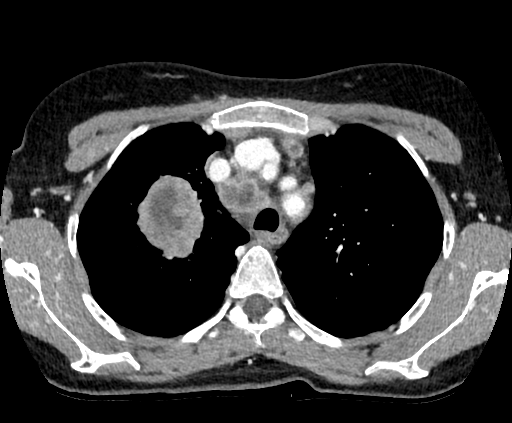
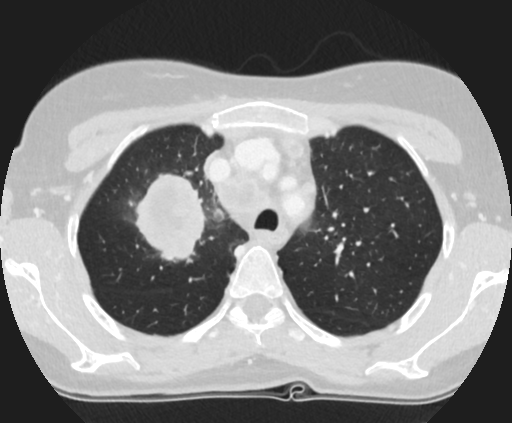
Chest CT with intravenous contrast, axial image, mediastinal window, then lung window.
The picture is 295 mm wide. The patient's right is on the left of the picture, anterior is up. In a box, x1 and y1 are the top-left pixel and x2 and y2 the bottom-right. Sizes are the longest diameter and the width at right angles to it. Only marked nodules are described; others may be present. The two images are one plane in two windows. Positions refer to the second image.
A solid lung mass is seen in the right upper lobe; it measures about 53 x 41 mm on this slice. It is of soft-tissue attenuation, about 60 HU. Its bounding box is x1=136 y1=173 x2=206 y2=262.